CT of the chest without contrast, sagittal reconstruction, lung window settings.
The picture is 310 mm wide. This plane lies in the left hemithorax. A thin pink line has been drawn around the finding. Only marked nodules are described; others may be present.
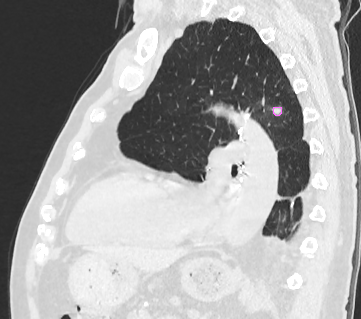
FINDINGS: There is a solid nodule in the left lung, posterior, measuring about 6 mm. It is of uniform soft-tissue density and hides the vessels within it.
Summary: 6 mm solid nodule in the left lung.